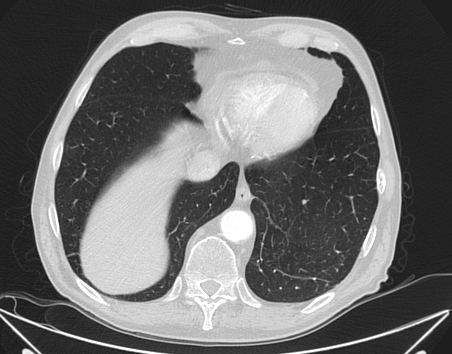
Chest CT, contrast-enhanced, series of five axial images, cranial to caudal, lung window (level -450, width 1500 HU).
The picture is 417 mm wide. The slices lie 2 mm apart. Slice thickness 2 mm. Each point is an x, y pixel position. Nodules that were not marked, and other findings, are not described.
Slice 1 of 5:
This slice shows a nodule of about 0.6 x 0.5 cm in the left lower lung, surrounded by aerated lung. Location on the image: (304, 202).
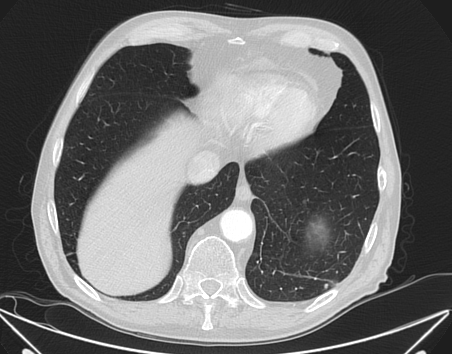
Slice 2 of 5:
Solid nodule in the left lower lobe, posterior, abutting the pleura, about 0.6 x 0.5 cm. It lies at (326, 286).
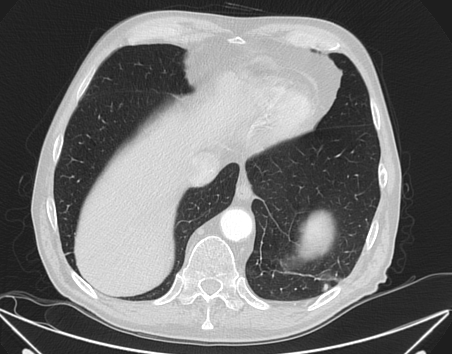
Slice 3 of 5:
There is a solid nodule in the left lower lobe, posteriorly, against the costal pleura, measuring about 0.6 x 0.5 cm. It is dense throughout, with no ground-glass part. Position: (326, 287).
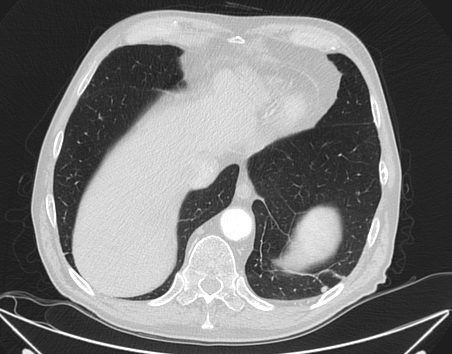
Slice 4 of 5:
Solid nodule in the left lower lobe, posteriorly, abutting the pleura, about 0.7 x 0.5 cm. It lies at (324, 289).
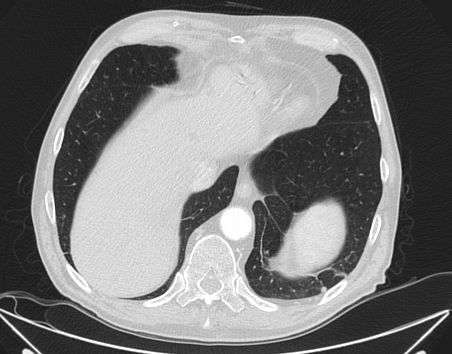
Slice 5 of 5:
There are two pulmonary nodules on this slice. (1) 0.4 x 0.3 cm nodule in the left lower lung, posterior, at (267, 252). (2) 0.7 x 0.5 cm solid nodule in the left lower lobe, posteriorly, against the costal pleura, at (323, 290).
Summary: Multiple pulmonary nodules in the left lung.